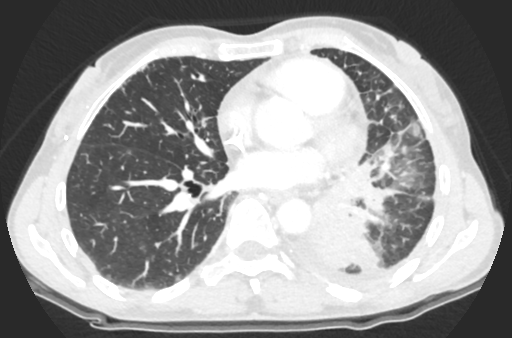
CT of the lungs with intravenous contrast, axial slice, lung window (level -550, width 1400 HU).
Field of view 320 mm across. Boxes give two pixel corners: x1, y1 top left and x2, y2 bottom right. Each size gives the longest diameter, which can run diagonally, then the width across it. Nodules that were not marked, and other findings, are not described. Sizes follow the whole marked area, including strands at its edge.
Findings: This slice shows at least two lesions. (1) 85 by 57 mm group of merging nodules or irregular mass in the left lung, posterior, within x1=310 y1=144 x2=399 y2=274. (2) Nodule, 10 by 6 mm, in the left lung, against the costal pleura, within x1=412 y1=122 x2=420 y2=137.
Impression: Multiple pulmonary lesions in the left lung, up to 85 mm here.